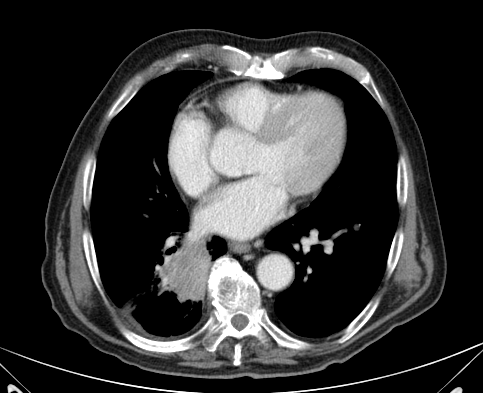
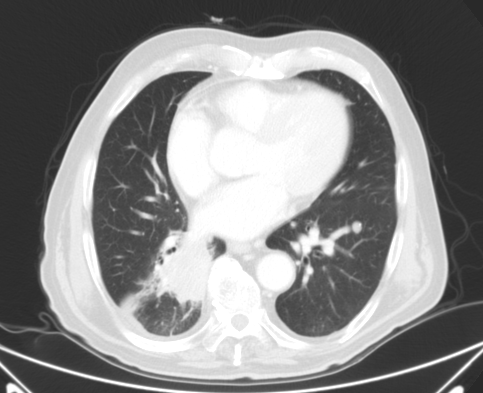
CT of the chest with intravenous contrast, transverse slice at the level of the lower lung zones, shown in a soft-tissue window and a lung window.
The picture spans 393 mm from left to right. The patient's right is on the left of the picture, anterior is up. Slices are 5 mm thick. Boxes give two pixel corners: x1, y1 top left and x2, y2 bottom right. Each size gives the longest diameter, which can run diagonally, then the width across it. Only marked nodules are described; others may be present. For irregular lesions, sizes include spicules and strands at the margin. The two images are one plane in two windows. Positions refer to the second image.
Findings: This slice shows at least three lesions. (1) Irregular mass or group of merging nodules, 96 by 62 mm, in the right lower zone, posteriorly, within x1=120 y1=220 x2=216 y2=315. (2) Pulmonary nodule, 7 mm, in the left lower lung, within x1=289 y1=221 x2=297 y2=227. (3) 10 by 8 mm pulmonary nodule in the left lower lung, away from the chest wall, within x1=353 y1=221 x2=361 y2=233.
IMPRESSION: Multiple pulmonary lesions in both lungs, up to 96 mm here.